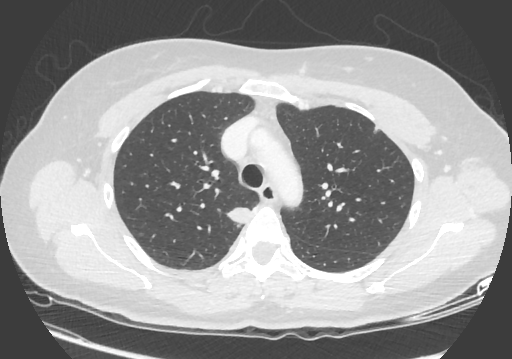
CT of the chest, series of six axial images, cranial to caudal, lung window.
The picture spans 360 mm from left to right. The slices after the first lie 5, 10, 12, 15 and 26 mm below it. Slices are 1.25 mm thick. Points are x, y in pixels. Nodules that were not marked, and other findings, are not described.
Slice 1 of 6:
Solid lung nodule in the right lung, about 1.8 x 1.2 cm. Position: (240, 215).
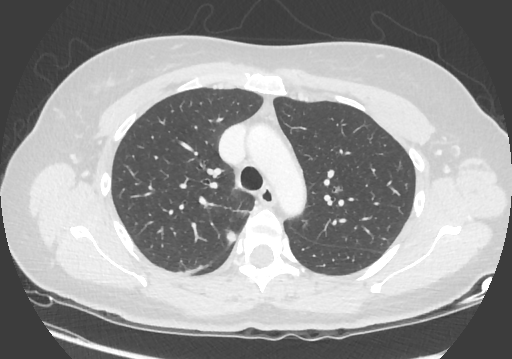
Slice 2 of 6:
Solid lung nodule in the right lung, posterior, about 0.8 x 0.7 cm. It lies at (231, 236).
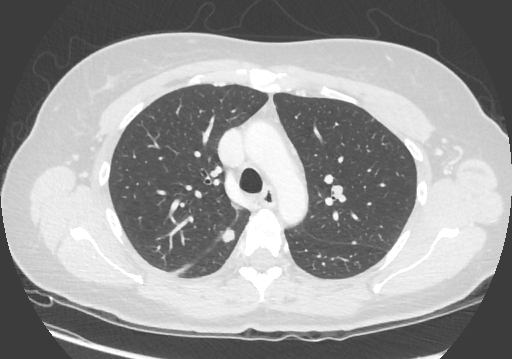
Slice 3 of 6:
Two nodules are seen on this slice. (1) Solid lung nodule, 1.1 x 0.9 cm, in the right lung, posterior, at (229, 236). (2) 0.9 x 0.8 cm lung nodule in the left lung, away from the chest wall, at (338, 190).
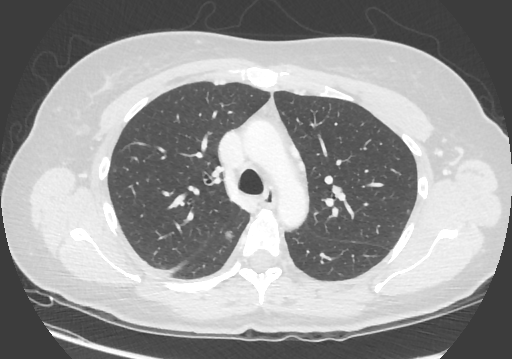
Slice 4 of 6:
There are two pulmonary nodules on this slice. (1) Solid lung nodule, 0.6 x 0.5 cm, in the right lung, posterior, at (229, 234). (2) Lung nodule, 0.9 x 0.7 cm, in the left lung, at (337, 192).
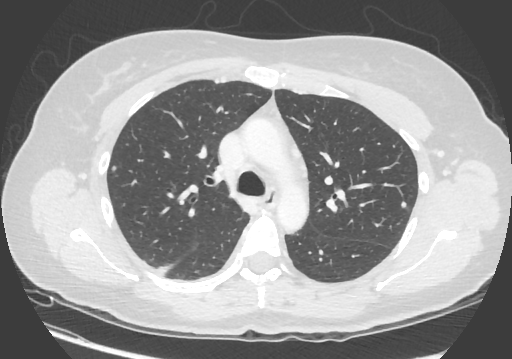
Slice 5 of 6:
There are two pulmonary nodules on this slice. (1) Lung nodule, 0.5 x 0.3 cm, in the right lung, peripheral, at (114, 169). (2) Lung nodule, 0.5 x 0.4 cm, in the left lung, peripheral, at (404, 204).
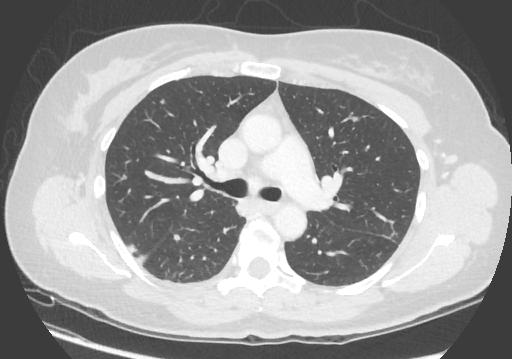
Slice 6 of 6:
There are four pulmonary nodules on this slice. (1) Lung nodule, 0.7 x 0.6 cm, in the right lung, posteriorly, in contact with the chest wall pleura, at (132, 248). (2) 0.9 x 0.8 cm lung nodule in the right lung, posteriorly, against the costal pleura, at (141, 259). (3) 0.5 x 0.5 cm lung nodule in the right lung, posterior, away from the chest wall, at (176, 238). (4) 0.4 x 0.4 cm lung nodule in the left lung, anteriorly, at (356, 120).
Conclusion: These slices show multiple nodules in both lungs.